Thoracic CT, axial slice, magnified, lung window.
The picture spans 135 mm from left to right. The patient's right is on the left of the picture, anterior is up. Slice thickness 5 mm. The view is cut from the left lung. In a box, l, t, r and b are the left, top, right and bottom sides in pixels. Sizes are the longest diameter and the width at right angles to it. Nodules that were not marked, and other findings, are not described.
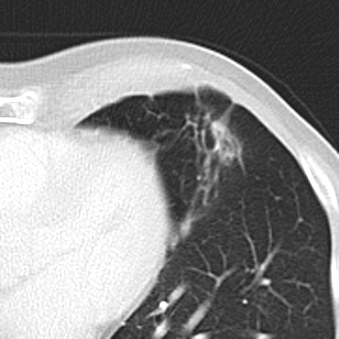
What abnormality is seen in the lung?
There is a lesion in the left lung, abutting the pleura, measuring about 19 x 12 mm.
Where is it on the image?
It lies within l=214, t=122, r=242, b=167.